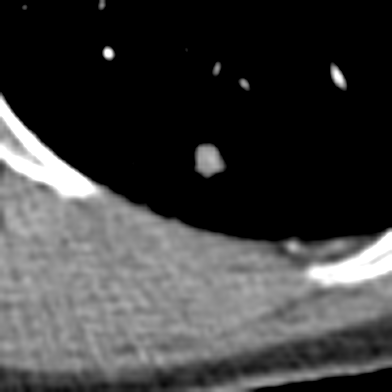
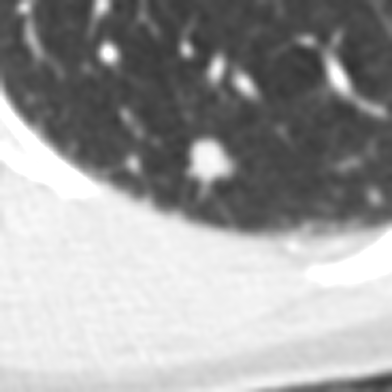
CT of the lungs, targeted transverse slice, mediastinal window, then lung window.
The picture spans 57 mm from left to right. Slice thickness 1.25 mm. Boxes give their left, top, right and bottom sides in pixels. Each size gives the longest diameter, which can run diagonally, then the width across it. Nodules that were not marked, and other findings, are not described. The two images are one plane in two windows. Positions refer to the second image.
On this image: A solid nodule is seen in the lung, peripheral; it measures about 6 mm on this slice. It is dense throughout, with no ground-glass part. It lies about 5 mm from the chest wall pleura. Its bounding box is left=192, top=145, right=233, bottom=182.
IMPRESSION: 6 mm solid nodule in the lung.